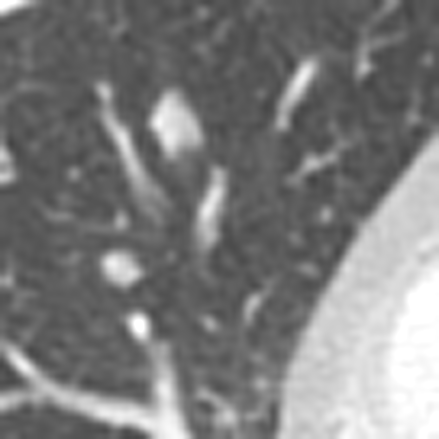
Chest CT, transverse slice, magnified, lung window settings.
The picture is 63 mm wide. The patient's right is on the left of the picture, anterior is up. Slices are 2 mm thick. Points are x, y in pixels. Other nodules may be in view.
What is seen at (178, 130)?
Solid nodule in the lung, away from the chest wall, about 1.0 x 0.8 cm.
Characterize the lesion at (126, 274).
Nodule, about 0.6 x 0.5 cm.